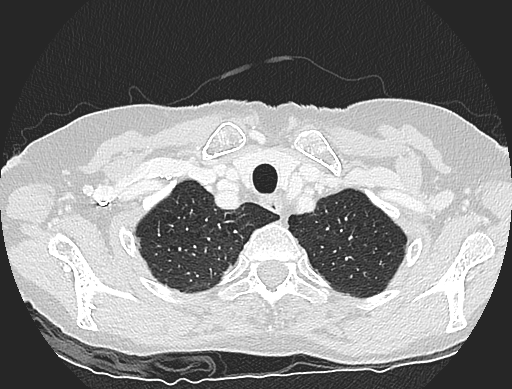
Chest CT, seven axial slices from top to bottom, lung window settings.
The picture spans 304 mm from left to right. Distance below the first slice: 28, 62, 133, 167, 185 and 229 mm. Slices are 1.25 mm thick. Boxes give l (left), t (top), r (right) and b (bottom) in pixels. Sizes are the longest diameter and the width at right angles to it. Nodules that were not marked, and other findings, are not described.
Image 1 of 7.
No marked nodule on this slice.
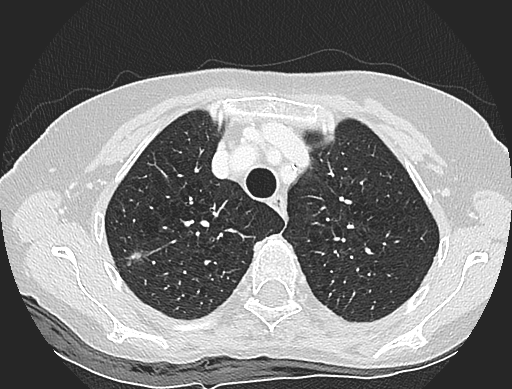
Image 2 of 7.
Nodule in the right upper zone, about 7 x 5 mm. It lies within l=131, t=252, r=141, b=260.
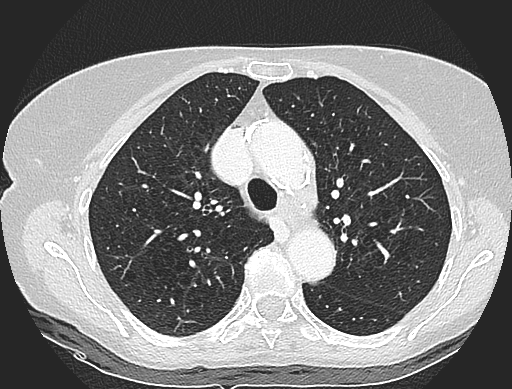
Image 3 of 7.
No nodule is marked on this slice.
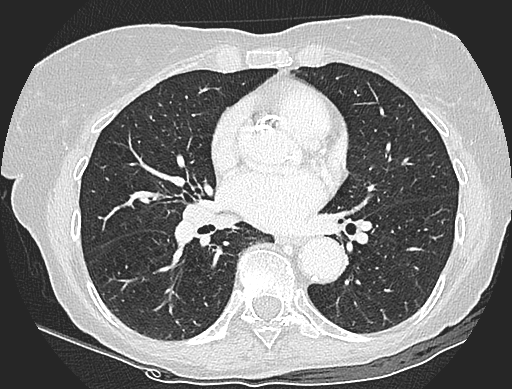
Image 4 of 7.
No marked nodule on this slice.
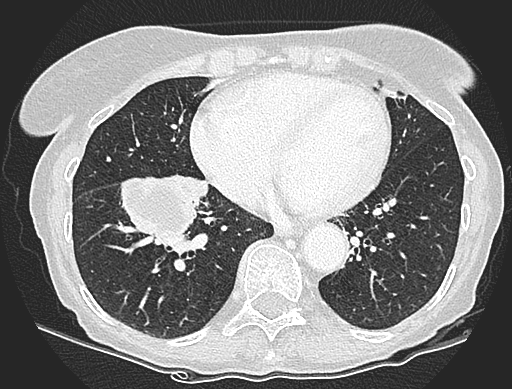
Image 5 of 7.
A solid mass is seen in the lower zone of the right lung; it measures about 52 x 42 mm on this slice. Location on the image: l=122, t=175, r=208, b=245.
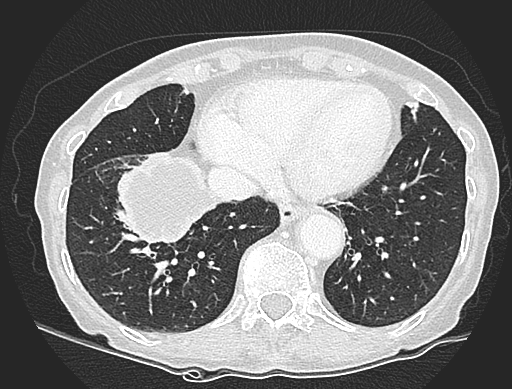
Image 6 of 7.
This slice shows a solid mass of about 62 x 54 mm in the lower zone of the right lung. It is dense throughout, with no ground-glass part. Location on the image: l=118, t=153, r=220, b=242.
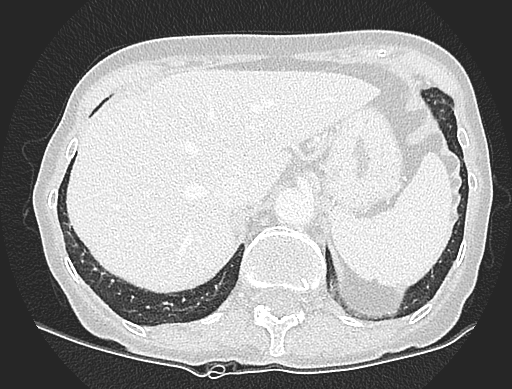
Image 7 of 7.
No nodule is recorded at this level.
IMPRESSION: These slices show two lesions in the right lung.